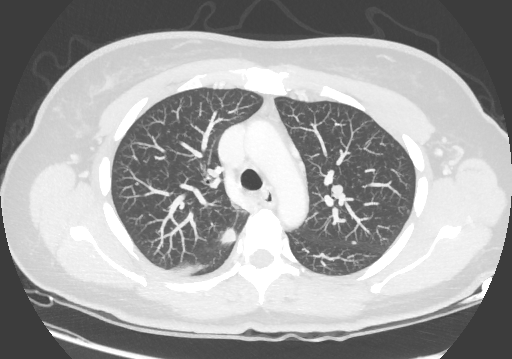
CT of the chest, contrast-enhanced, 9 mm axial MIP, lung window.
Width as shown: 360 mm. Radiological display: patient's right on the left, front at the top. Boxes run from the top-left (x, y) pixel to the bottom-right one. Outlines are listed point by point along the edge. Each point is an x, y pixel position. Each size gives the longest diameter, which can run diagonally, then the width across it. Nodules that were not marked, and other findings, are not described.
On this image: Two nodules are seen on this projection. (1) Solid pulmonary nodule, 1.4 x 1.0 cm, in the right lung, posteriorly, outline 233,228 230,229 228,228 223,235 221,242 223,243 224,246 227,246 236,241 237,232. (2) 1.0 x 0.8 cm pulmonary nodule in the left lung, within (332, 185) to (343, 199).
IMPRESSION: Multiple pulmonary nodules in both lungs, up to 1.4 cm here.